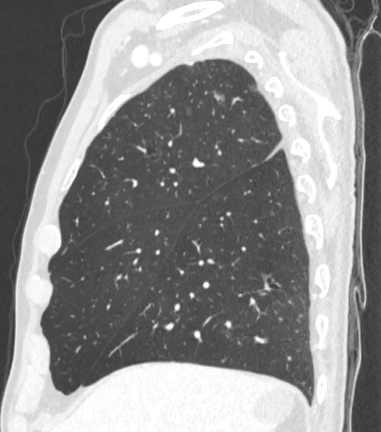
Chest CT, sagittal reformat, lung window.
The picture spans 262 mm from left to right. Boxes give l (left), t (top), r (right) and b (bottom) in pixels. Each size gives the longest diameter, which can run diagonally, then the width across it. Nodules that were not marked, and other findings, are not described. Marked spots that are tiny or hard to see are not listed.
There is a nodule in the upper lobe, measuring about 0.6 x 0.5 cm. Its bounding box is l=219, t=95, r=225, b=101.